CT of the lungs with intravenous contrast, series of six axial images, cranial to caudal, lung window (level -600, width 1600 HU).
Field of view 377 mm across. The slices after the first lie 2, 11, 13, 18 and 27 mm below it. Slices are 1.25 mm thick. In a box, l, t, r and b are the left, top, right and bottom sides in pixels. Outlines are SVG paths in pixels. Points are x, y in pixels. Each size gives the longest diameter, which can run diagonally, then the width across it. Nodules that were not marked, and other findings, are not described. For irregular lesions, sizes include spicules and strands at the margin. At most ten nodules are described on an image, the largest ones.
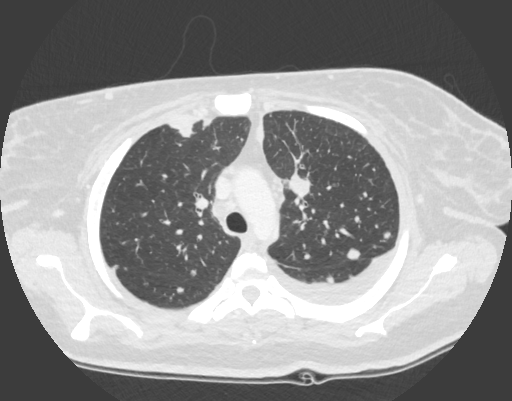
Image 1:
At least 12 lesions are seen on this slice. (1) 5 mm nodule in the upper zone of the right lung, posterior, within l=112, t=265, r=119, b=271. (2) Nodule, 7 x 5 mm, in the upper zone of the right lung, posterior, peripheral, within l=175, t=288, r=184, b=294. (3) 33 x 14 mm irregular mass or group of merging nodules in the upper zone of the right lung, anterior, abutting the pleura, within l=169, t=119, r=213, b=138. (4) 4 mm nodule in the right upper lung, surrounded by aerated lung, at (201, 238). (5) Solid nodule, 21 x 16 mm, in the left upper zone, within l=289, t=173, r=308, b=200. (6) Nodule, 6 mm, in the upper zone of the left lung, posterior, away from the chest wall, within l=304, t=252, r=310, b=261. (7) 6 mm nodule in the left upper lung, posterior, in contact with the chest wall pleura, within l=326, t=275, r=333, b=283. (8) Nodule, 12 x 11 mm, in the left upper zone, posteriorly, peripheral, within l=347, t=248, r=361, b=260. (9) Nodule, 7 x 4 mm, in the upper zone of the left lung, away from the chest wall, at (357, 219). (10) Nodule, 7 mm, in the upper zone of the left lung, posterior, close to the pleura, within l=382, t=231, r=391, b=240.
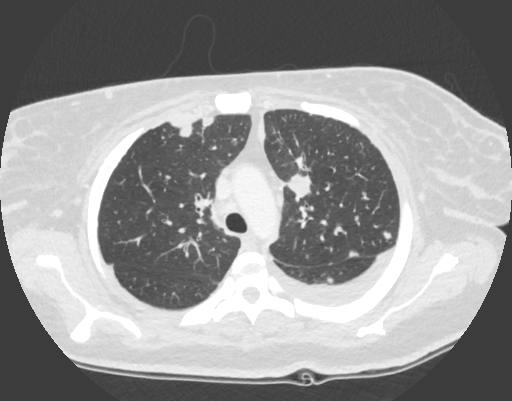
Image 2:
This slice shows at least eight lesions. (1) Irregular mass or group of merging nodules, 32 x 15 mm, in the upper zone of the right lung, anteriorly, abutting the pleura, within l=170, t=116, r=213, b=137. (2) 9 x 6 mm solid nodule in the left upper lung, within l=296, t=157, r=302, b=169. (3) Solid nodule, 20 x 18 mm, in the upper zone of the left lung, within l=287, t=174, r=310, b=200. (4) 6 mm nodule in the upper zone of the left lung, posterior, in contact with the chest wall pleura, within l=326, t=277, r=333, b=283. (5) Nodule, 9 mm, in the left upper lung, away from the chest wall, within l=335, t=226, r=345, b=236. (6) 9 x 6 mm nodule in the left upper lung, posterior, within l=348, t=250, r=359, b=258. (7) 5 mm nodule in the left upper lung, at (357, 218). (8) 8 x 6 mm nodule in the left upper zone, posterior, subpleural, within l=383, t=231, r=392, b=239.
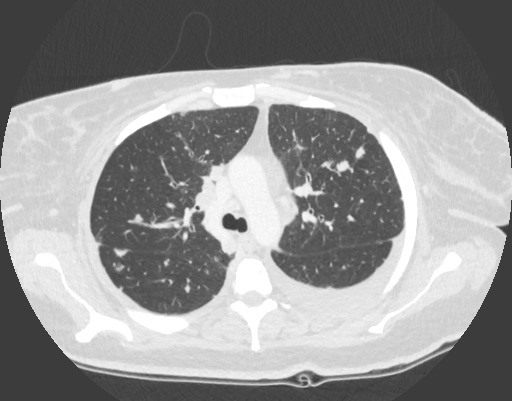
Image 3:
Numerous pulmonary lesions are seen on this slice. (1) 10 x 7 mm cluster of touching nodules or irregular nodule in the right upper lung, posteriorly, outline M113 264L116 268L117 273L126 266L121 265L117 268L115 266V263Z. (2) 12 x 7 mm nodule in the right lung, within l=113, t=248, r=128, b=258. (3) Nodule, 7 mm, in the right lung, surrounded by aerated lung, within l=135, t=214, r=143, b=222. (4) 6 x 4 mm nodule in the right upper zone, posteriorly, surrounded by aerated lung, within l=164, t=260, r=170, b=266. (5) 5 mm nodule in the right lung, anteriorly, abutting the pleura, within l=180, t=111, r=186, b=117. (6) 36 x 16 mm group of merging nodules or irregular mass in the right lung, outline M224 165L212 167L209 177H201L203 180L201 191L196 199V203L200 207L204 209L207 208L214 191L213 179L219 177Z. (7) Solid nodule, 15 x 12 mm, in the left upper lung, within l=294, t=181, r=313, b=198. (8) Nodule, 9 x 4 mm, in the left lung, surrounded by aerated lung, within l=322, t=161, r=332, b=167. (9) 12 x 8 mm nodule in the left lung, away from the chest wall, within l=336, t=161, r=351, b=172. (10) Nodule, 11 x 7 mm, in the upper zone of the left lung, anteriorly, close to the pleura, within l=356, t=145, r=365, b=158.
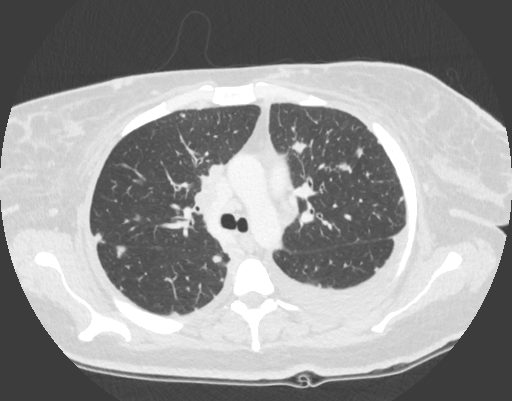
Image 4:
This slice shows eight pulmonary nodules. (1) Nodule, 7 mm, in the right lung, within l=96, t=233, r=103, b=243. (2) 11 x 7 mm nodule in the right lung, within l=117, t=245, r=126, b=257. (3) Nodule, 7 mm, in the right lung, posterior, within l=213, t=256, r=222, b=263. (4) Nodule, 4 x 2 mm, in the right lung, posteriorly, at (222, 280). (5) 10 x 8 mm nodule in the left lung, anterior, within l=293, t=142, r=306, b=152. (6) 17 x 14 mm solid nodule in the left upper zone, within l=294, t=181, r=316, b=199. (7) Nodule, 10 x 7 mm, in the left lung, within l=339, t=163, r=351, b=171. (8) Nodule, 7 x 5 mm, in the left upper lung, anterior, within l=357, t=148, r=363, b=158.
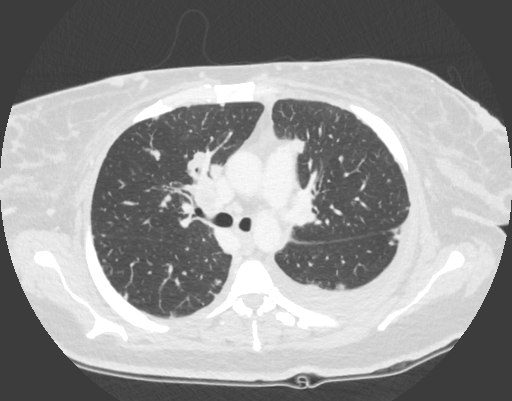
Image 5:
At least eight nodules are seen on this slice. (1) 10 x 6 mm nodule in the right lung, anteriorly, away from the chest wall, within l=150, t=150, r=160, b=161. (2) Nodule, 22 x 13 mm, in the right lung, anteriorly, within l=187, t=153, r=207, b=181. (3) 4 mm nodule in the right lung, posterior, at (218, 282). (4) 5 mm nodule in the right lung, anteriorly, in contact with the chest wall pleura, within l=219, t=102, r=225, b=107. (5) Nodule, 12 x 12 mm, in the left lung, anteriorly, within l=292, t=138, r=306, b=153. (6) 7 mm nodule in the left mid zone, posteriorly, within l=337, t=283, r=346, b=289. (7) 6 x 3 mm nodule in the left lung, posterior, in contact with the chest wall pleura, within l=388, t=242, r=395, b=245. (8) 11 x 9 mm irregular nodule or cluster of touching nodules in the left lung, posteriorly, in contact with the chest wall pleura, within l=391, t=227, r=400, b=241.
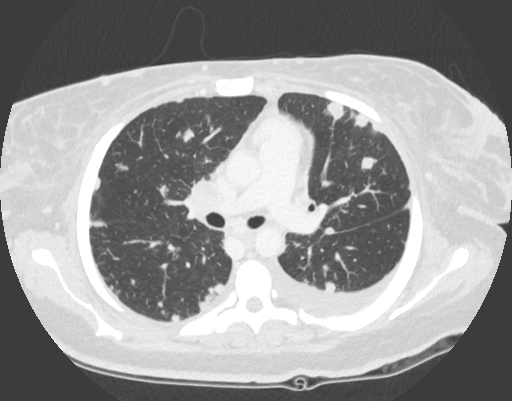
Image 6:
Numerous pulmonary nodules are seen on this slice. (1) Nodule, 8 x 6 mm, in the mid zone of the right lung, surrounded by aerated lung, within l=167, t=242, r=175, b=252. (2) Nodule, 7 mm, in the right mid lung, posteriorly, within l=171, t=314, r=179, b=321. (3) Nodule, 10 x 8 mm, in the right mid zone, anterior, within l=183, t=130, r=194, b=141. (4) Solid nodule, 26 x 13 mm, in the mid zone of the right lung, posterior, within l=199, t=283, r=226, b=311. (5) 6 mm nodule in the left mid zone, posterior, within l=322, t=264, r=328, b=271. (6) Nodule, 7 mm, in the left mid lung, within l=326, t=227, r=333, b=236. (7) 10 x 8 mm nodule in the mid zone of the left lung, posteriorly, within l=325, t=280, r=336, b=292. (8) Solid nodule, 16 x 12 mm, in the left mid zone, anteriorly, against the costal pleura, within l=328, t=102, r=344, b=120. (9) 26 x 12 mm cluster of touching nodules or irregular nodule in the mid zone of the left lung, anteriorly, abutting the pleura, outline M352 111V118L356 120L355 126L363 128L365 124L369 122L373 129L377 131H381V128L370 118L357 114Z. (10) Nodule, 14 x 10 mm, in the left mid zone, away from the chest wall, within l=362, t=156, r=377, b=169.
Impression: These slices show multiple lesions in both lungs.